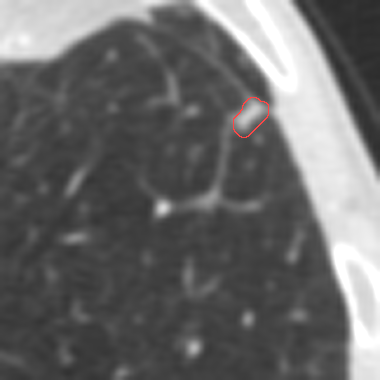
CT of the lungs, targeted axial image, lung window.
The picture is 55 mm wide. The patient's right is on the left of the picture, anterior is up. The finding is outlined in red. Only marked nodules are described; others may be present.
- Findings: This slice shows a nodule of about 6 x 3 mm in the lung.